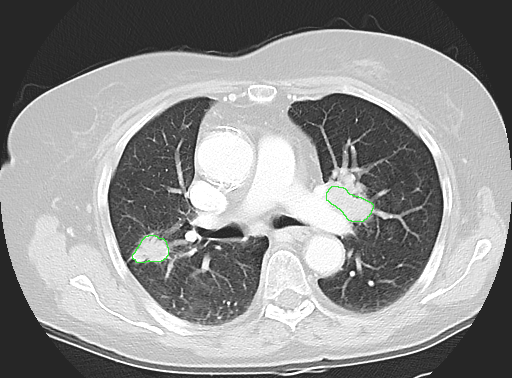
CT of the lungs, axial image, lung window (level -500, width 1500 HU).
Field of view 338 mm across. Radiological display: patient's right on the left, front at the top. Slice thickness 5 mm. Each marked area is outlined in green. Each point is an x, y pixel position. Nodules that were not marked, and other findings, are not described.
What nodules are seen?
There are two pulmonary lesions on this slice. (1) 24 by 18 mm solid mass in the mid zone of the right lung, at (153, 249). (2) Solid mass, 32 by 19 mm, in the left lung, at (356, 209).